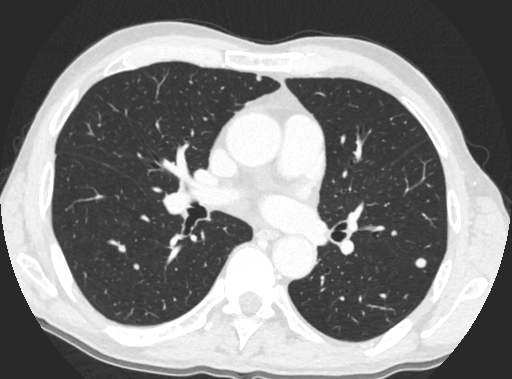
CT of the chest with intravenous contrast, five axial slices from top to bottom, lung window (level -550, width 1400 HU).
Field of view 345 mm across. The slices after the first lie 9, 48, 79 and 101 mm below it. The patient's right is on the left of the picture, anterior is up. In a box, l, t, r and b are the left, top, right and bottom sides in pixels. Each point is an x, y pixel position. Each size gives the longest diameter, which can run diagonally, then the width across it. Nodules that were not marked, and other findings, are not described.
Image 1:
This slice shows three pulmonary nodules. (1) Lung nodule, 6 by 4 mm, in the right mid zone, surrounded by aerated lung, within l=119, t=245, r=125, b=252. (2) 5 mm lung nodule in the mid zone of the right lung, posteriorly, away from the chest wall, within l=132, t=264, r=139, b=270. (3) 8 mm solid lung nodule in the left mid zone, close to the pleura, within l=416, t=259, r=427, b=268.
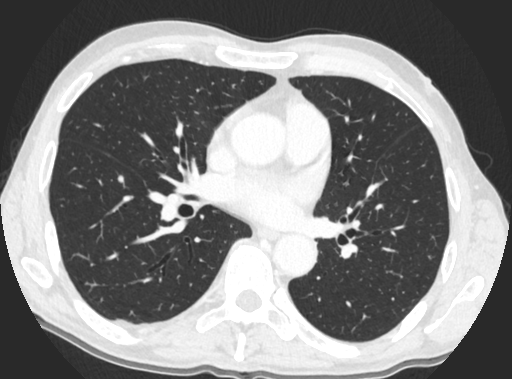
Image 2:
A lung nodule is seen in the mid zone of the right lung, away from the chest wall; it measures about 5 mm on this slice. Its bounding box is l=118, t=176, r=124, b=183.
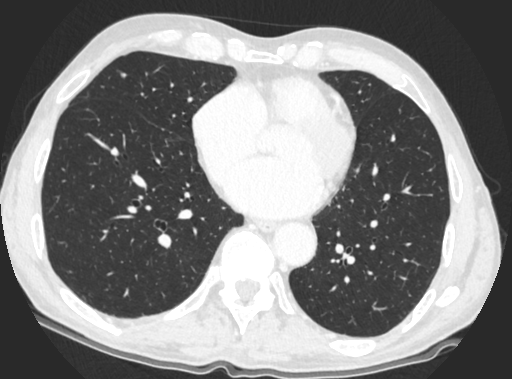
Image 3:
A lung nodule is seen in the right lower zone, anteriorly; it measures about 4 mm on this slice. It lies at (124, 75).
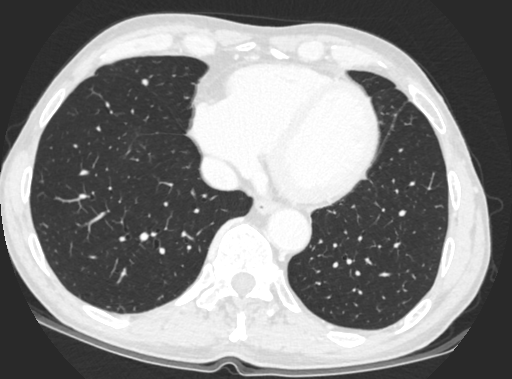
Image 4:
A lung nodule is seen in the lower zone of the right lung, anterior, away from the chest wall; it measures about 6 mm on this slice. It lies within l=142, t=79, r=149, b=86.
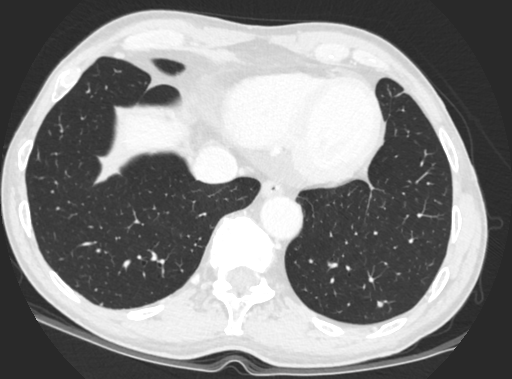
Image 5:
Lung nodule in the left lower zone, posteriorly, close to the pleura, about 4 mm. Location on the image: (379, 304).
IMPRESSION: Multiple pulmonary nodules in both lungs.